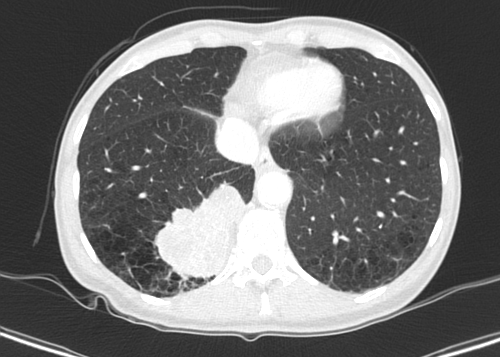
CT of the lungs with intravenous contrast, an overview slice, then enlarged views.
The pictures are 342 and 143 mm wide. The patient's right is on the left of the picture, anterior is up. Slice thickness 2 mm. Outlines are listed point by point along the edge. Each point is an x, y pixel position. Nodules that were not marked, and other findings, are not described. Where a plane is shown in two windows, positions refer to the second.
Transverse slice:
There is a solid mass in the right lower lobe, posterior, measuring about 7.3 x 5.0 cm. Its edge follows 234,188 221,186 192,212 189,209 176,212 176,222 168,224 159,234 160,255 182,280 192,275 208,277 221,272 235,245 236,223 250,208.
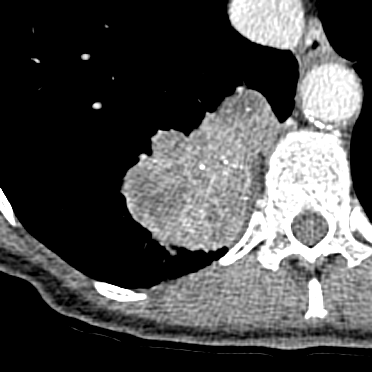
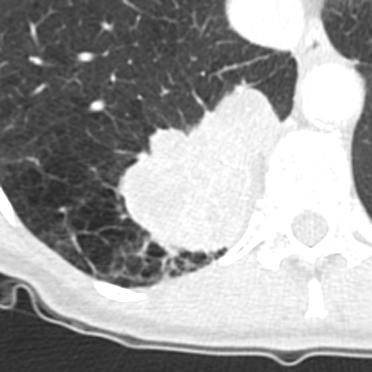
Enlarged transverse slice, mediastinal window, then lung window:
About 7.3 x 5.0 cm here. It is of uniform soft-tissue density and hides the vessels within it. It is of soft-tissue attenuation, about 80 HU. Outline: 261,93 237,89 187,134 156,136 156,154 142,157 127,174 128,212 168,257 186,248 213,252 237,243 262,195 264,156 289,129.
Conclusion: Solid mass in the right lower lobe, up to 7.3 cm on these images. A lung mass over 3 cm is treated as cancer until proven otherwise and usually needs PET/CT and tissue sampling.